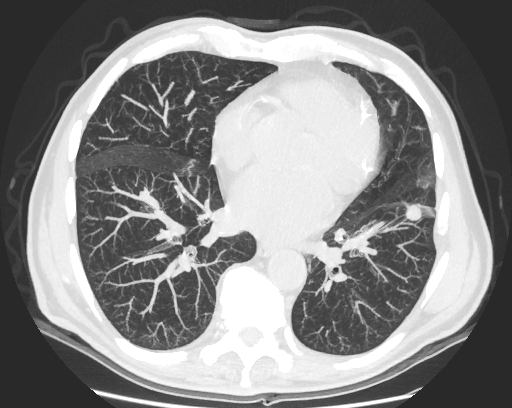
CT of the chest without contrast, 11 mm axial MIP, lung window settings.
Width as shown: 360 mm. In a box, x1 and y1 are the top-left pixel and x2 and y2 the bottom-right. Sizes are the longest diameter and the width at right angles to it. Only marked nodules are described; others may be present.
This projection shows a solid pulmonary nodule of about 14 by 13 mm in the left lower zone. Location on the image: x1=406 y1=203 x2=422 y2=221.